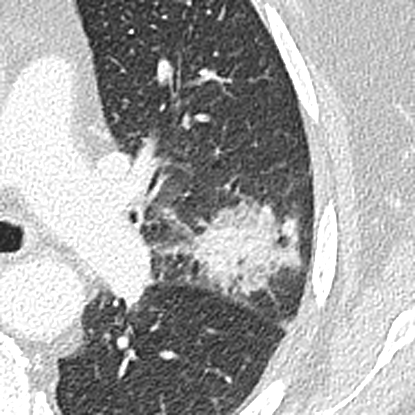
CT of the lungs, enlarged transverse slice, lung window.
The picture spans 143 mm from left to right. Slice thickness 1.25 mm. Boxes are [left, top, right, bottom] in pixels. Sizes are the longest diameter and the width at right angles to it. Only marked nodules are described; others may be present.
{"findings": "Solid mass in the lung, close to the pleura, about 4.5 x 3.4 cm.", "position": "It lies within [172, 201, 301, 299]."}